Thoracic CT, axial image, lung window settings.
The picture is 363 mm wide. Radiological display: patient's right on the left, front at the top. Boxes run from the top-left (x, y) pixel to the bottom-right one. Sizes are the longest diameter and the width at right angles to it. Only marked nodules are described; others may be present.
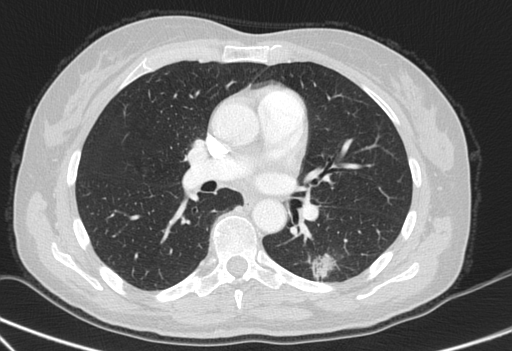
A solid nodule is seen in the mid zone of the left lung, posteriorly; it measures about 2.0 x 1.7 cm on this slice. Location on the image: (312, 253) to (336, 279).